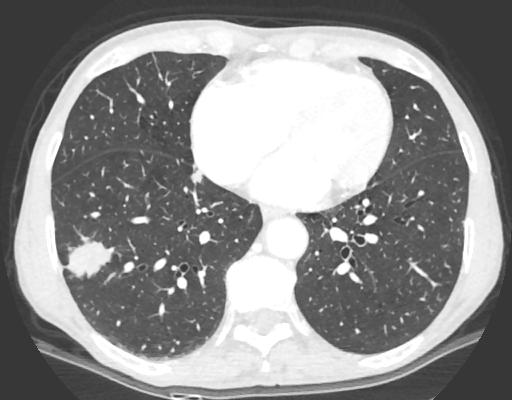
Thoracic CT, contrast-enhanced, an overview slice, then enlarged views.
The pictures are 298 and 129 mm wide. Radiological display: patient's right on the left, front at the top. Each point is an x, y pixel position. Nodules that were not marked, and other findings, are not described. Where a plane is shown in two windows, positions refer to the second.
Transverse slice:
This slice shows two pulmonary nodules. (1) Solid nodule, 2.6 x 2.0 cm, in the right lower zone, at (88, 259). (2) Nodule, 0.8 x 0.7 cm, in the right lower zone, at (197, 176).
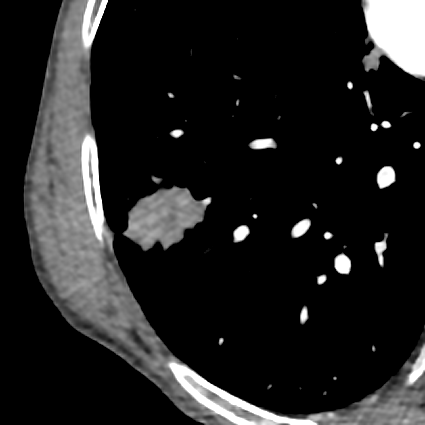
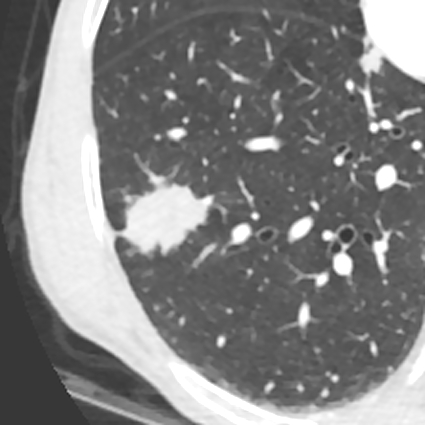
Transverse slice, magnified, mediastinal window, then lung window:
This slice shows two pulmonary nodules. (1) Solid nodule, 2.6 x 2.0 cm, in the right lower zone, at (162, 219). (2) Nodule, 0.8 x 0.7 cm, in the right lung, at (371, 61).
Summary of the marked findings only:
Multiple pulmonary nodules in the right lung.